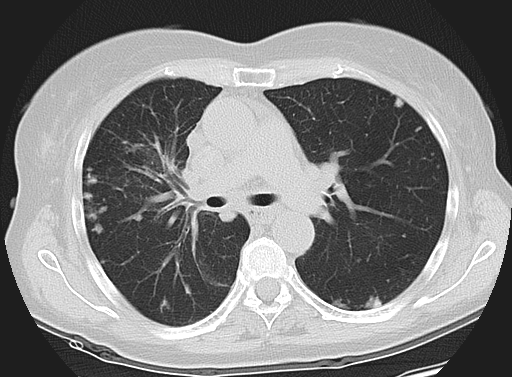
Thoracic CT, axial slice, lung window settings.
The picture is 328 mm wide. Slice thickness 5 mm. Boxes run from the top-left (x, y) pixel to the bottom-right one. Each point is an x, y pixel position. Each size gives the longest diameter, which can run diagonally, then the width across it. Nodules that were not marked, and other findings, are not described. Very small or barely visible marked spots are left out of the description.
This slice shows at least nine nodules. (1) Pulmonary nodule, 6 mm, in the mid zone of the right lung, against the costal pleura, within (84, 192) to (92, 201). (2) Pulmonary nodule, 4 mm, in the right mid lung, subpleural, within (87, 167) to (93, 171). (3) Cluster of touching nodules or irregular nodule, 8 x 6 mm, in the right lung, within (88, 173) to (96, 183). (4) 6 mm pulmonary nodule in the right mid zone, within (87, 213) to (96, 220). (5) 6 mm pulmonary nodule in the right mid zone, close to the pleura, within (95, 224) to (103, 233). (6) Pulmonary nodule, 8 x 5 mm, in the right mid zone, peripheral, within (98, 206) to (108, 214). (7) 7 mm pulmonary nodule in the left mid zone, anterior, against the costal pleura, within (395, 97) to (403, 107). (8) 3 mm pulmonary nodule in the left mid zone, at (432, 154). (9) 4 x 2 mm pulmonary nodule in the left mid zone, peripheral, at (438, 166).